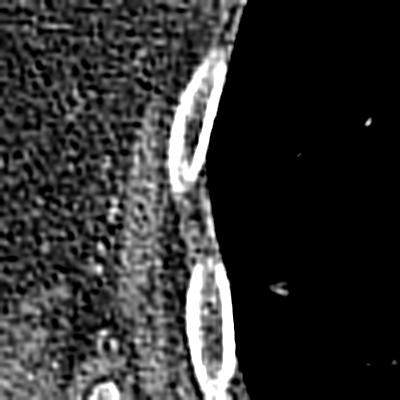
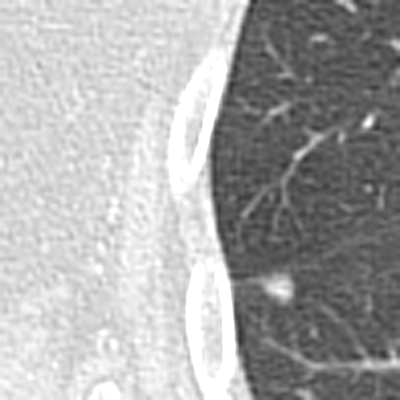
CT of the chest, magnified axial image, mediastinal window, then lung window.
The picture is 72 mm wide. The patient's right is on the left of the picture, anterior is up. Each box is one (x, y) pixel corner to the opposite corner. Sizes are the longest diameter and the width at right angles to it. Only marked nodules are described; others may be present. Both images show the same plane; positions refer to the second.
- Findings: A nodule is seen in the lung, subpleural; it measures about 0.6 x 0.6 cm on this slice.
- Position: Its bounding box is (263, 273) to (297, 305).
- Impression: Nodule in the lung, mean diameter 0.6 cm.